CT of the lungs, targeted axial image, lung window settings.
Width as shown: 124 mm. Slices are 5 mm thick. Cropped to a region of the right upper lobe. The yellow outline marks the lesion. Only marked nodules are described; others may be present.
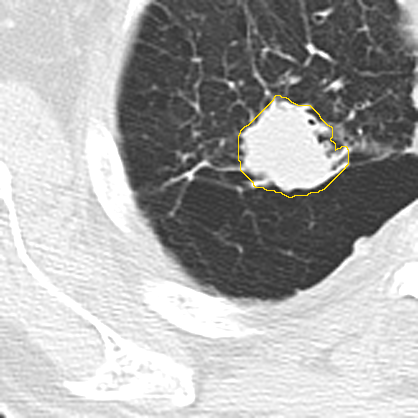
A solid mass is seen in the right upper lobe, away from the chest wall; it measures about 32 by 28 mm on this slice.